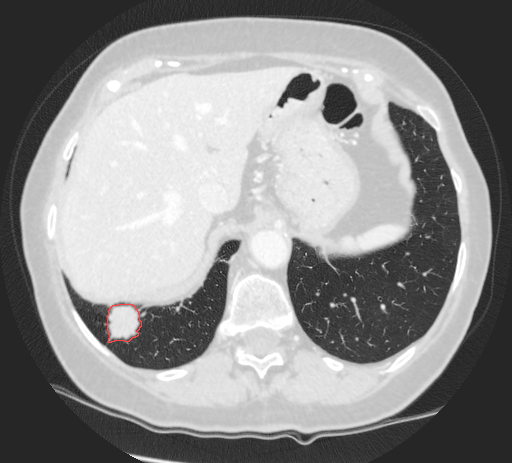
CT of the lungs, transverse slice, lung window.
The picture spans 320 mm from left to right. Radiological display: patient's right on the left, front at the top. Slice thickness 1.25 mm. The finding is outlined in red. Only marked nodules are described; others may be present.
On this image: Solid nodule in the basal zone of the right lung, about 2.7 x 2.3 cm. It is dense throughout, with no ground-glass part.
Summary: Solid nodule in the right basal lung, 2.7 cm.